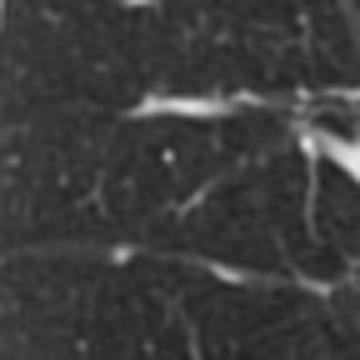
Thoracic CT, magnified axial slice, lung window settings.
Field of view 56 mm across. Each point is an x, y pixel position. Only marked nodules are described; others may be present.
FINDINGS: This slice shows a nodule of about 0.4 x 0.3 cm in the lung. Location on the image: (125, 254).